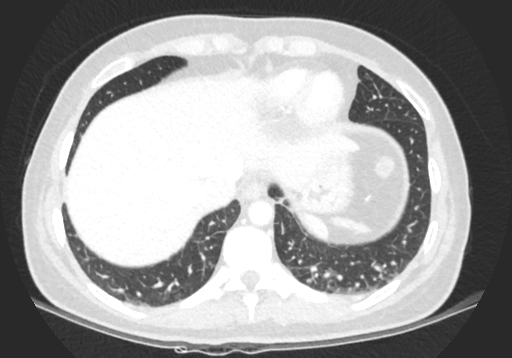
Chest CT, axial image, lung window (level -550, width 1400 HU).
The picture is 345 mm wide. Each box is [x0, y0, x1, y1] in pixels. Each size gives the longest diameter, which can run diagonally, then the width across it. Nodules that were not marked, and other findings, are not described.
FINDINGS: There is a pulmonary nodule in the left basal lung, posterior, measuring about 0.5 x 0.4 cm. Position: [306, 278, 312, 283].